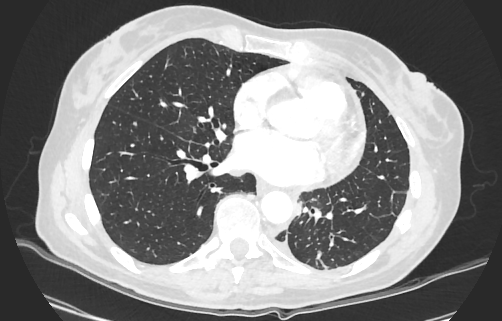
CT of the lungs, contrast-enhanced, transverse slice, lung window settings.
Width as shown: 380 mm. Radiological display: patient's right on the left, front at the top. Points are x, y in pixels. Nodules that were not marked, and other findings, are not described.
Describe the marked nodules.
Three nodules are seen on this slice. (1) 4 mm lung nodule in the right lung, away from the chest wall, at (135, 124). (2) Lung nodule, 3 mm, in the right lung, away from the chest wall, at (162, 139). (3) 3 mm lung nodule in the left lower lung, anteriorly, in contact with the chest wall pleura, at (389, 114).